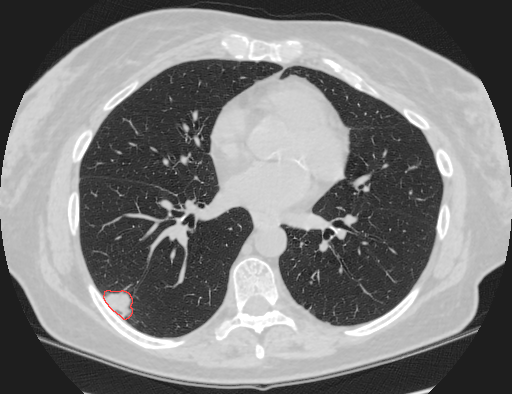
Thoracic CT, non-contrast, axial slice, lung window.
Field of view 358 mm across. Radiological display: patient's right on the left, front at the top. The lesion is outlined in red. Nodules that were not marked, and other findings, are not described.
Description: There is a solid nodule in the right lung, posteriorly, abutting the pleura, measuring about 2.4 x 1.5 cm.
Conclusion: Solid nodule in the right lung, 2.4 cm.